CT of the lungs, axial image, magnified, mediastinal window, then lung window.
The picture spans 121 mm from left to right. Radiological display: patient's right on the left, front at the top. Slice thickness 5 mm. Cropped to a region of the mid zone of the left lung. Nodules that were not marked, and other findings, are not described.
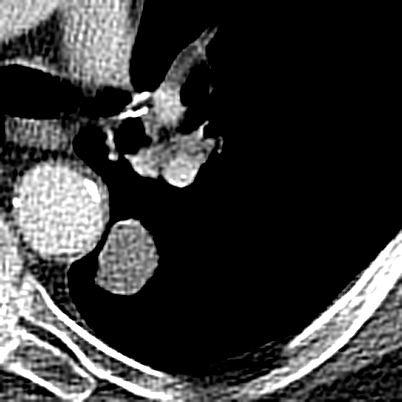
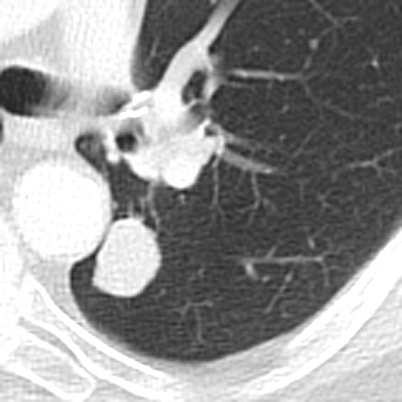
Description: This slice shows a solid nodule of about 26 by 21 mm in the left mid lung. It is dense throughout, with no ground-glass part. On the soft-tissue window it remains visible, about 10 HU.
Conclusion: 26 mm solid nodule in the left mid zone.